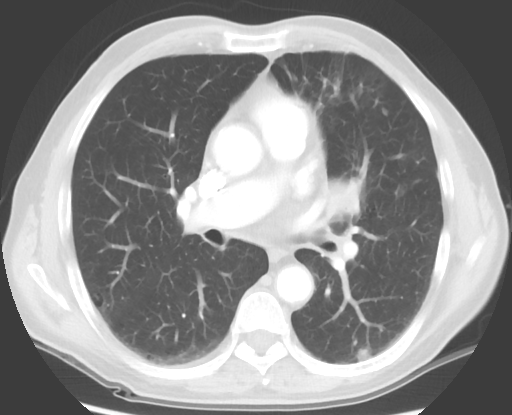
CT of the chest, contrast-enhanced, whole-chest slice followed by magnified views.
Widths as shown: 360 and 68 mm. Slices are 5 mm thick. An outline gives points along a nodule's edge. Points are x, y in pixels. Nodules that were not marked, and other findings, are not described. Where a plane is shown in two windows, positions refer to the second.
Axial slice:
This slice shows a nodule of about 11 x 10 mm in the left mid lung, posterior, abutting the pleura. Outline: 357,360 365,360 371,356 368,349 359,349 357,353.
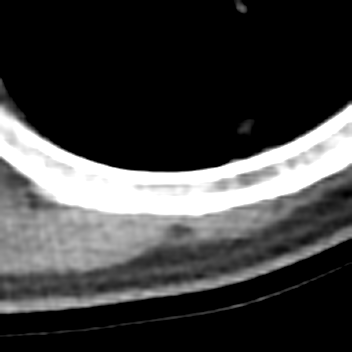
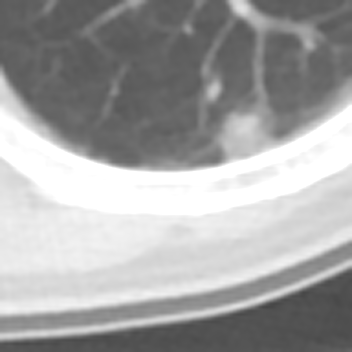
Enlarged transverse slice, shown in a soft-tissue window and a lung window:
A nodule is seen in the left mid lung, abutting the pleura; it measures about 11 x 10 mm on this slice. Outline: 220,154 249,157 271,142 263,116 227,115 220,130.
IMPRESSION: Nodule in the mid zone of the left lung, up to 11 mm on these images.